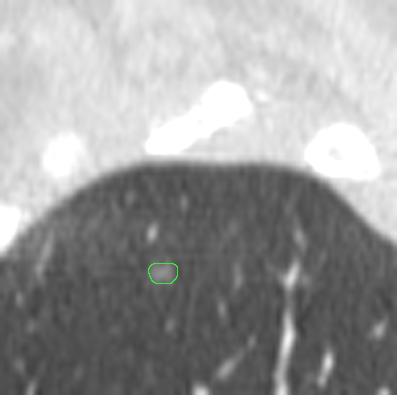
Thoracic CT, targeted sagittal reconstruction, lung window (level -600, width 1600 HU).
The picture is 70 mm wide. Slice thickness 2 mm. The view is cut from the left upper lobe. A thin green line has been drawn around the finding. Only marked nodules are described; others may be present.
There is a nodule in the left upper lobe, measuring about 5 mm.